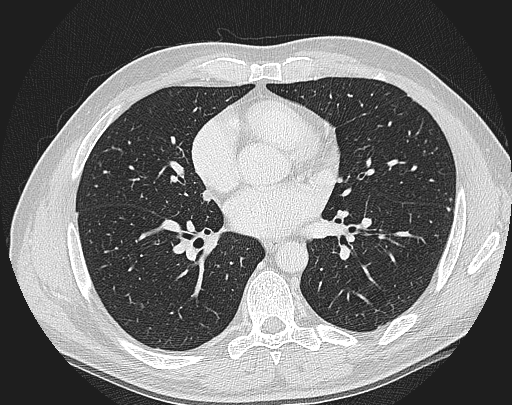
Chest CT, contrast-enhanced, axial image, lung window settings.
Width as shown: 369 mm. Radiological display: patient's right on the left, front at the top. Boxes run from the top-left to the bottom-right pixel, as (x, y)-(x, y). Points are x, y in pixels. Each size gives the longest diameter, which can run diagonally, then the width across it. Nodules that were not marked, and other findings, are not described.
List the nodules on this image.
This slice shows four pulmonary nodules. (1) 0.9 x 0.7 cm solid lung nodule in the right lung, within (203, 190)-(212, 202). (2) 0.5 x 0.4 cm lung nodule in the left lung, at (340, 180). (3) Lung nodule, 0.4 x 0.3 cm, in the left lung, abutting the pleura, at (449, 209). (4) 0.3 x 0.2 cm lung nodule in the left lung, against the costal pleura, at (451, 199).